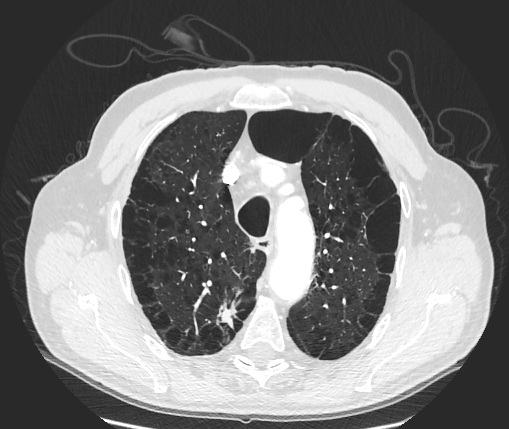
Thoracic CT with intravenous contrast, axial slice, lung window.
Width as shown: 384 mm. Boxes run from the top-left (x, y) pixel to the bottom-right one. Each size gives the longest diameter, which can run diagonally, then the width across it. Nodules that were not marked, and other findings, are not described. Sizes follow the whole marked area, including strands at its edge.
On this image: At least two nodules are seen on this slice. (1) 22 x 14 mm irregular nodule or cluster of touching nodules in the right upper lung, posteriorly, within (218, 301) to (236, 330). (2) Solid nodule, 6 mm, within (249, 247) to (256, 253).
Conclusion: Multiple pulmonary nodules, up to 22 mm here.